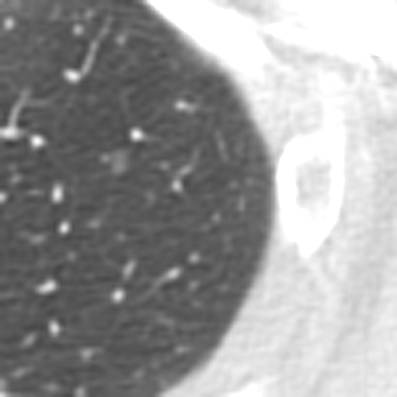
CT of the lungs, magnified transverse slice, lung window settings.
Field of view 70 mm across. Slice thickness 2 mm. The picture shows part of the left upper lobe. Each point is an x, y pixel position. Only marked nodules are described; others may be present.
On this image: There is a nodule in the left upper lobe, away from the chest wall, measuring about 0.5 x 0.3 cm. Location on the image: (120, 161).
Summary: Left upper lobe: nodule, 0.5 cm.